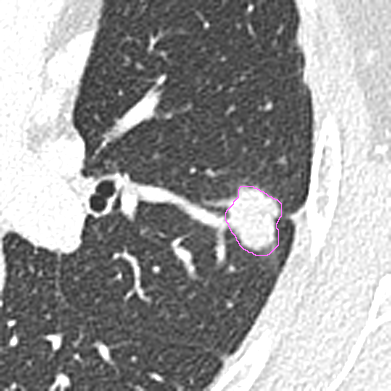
Thoracic CT, enlarged axial slice, lung window (level -600, width 1500 HU).
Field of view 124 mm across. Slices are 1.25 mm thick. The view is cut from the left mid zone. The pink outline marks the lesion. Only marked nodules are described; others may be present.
{"findings": "Solid lung nodule in the left mid zone, subpleural, about 2.2 x 1.7 cm.", "appearance": "It is dense throughout, with no ground-glass part.", "impression": "Left mid lung: solid lung nodule, 2.2 cm."}